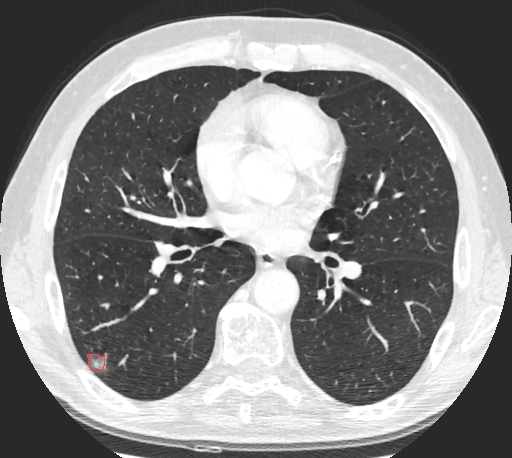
Thoracic CT with intravenous contrast, axial slice, lung window (level -550, width 1400 HU).
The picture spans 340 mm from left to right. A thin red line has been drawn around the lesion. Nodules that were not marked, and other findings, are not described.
FINDINGS: There is a solid nodule in the right lung, posteriorly, measuring about 14 by 11 mm.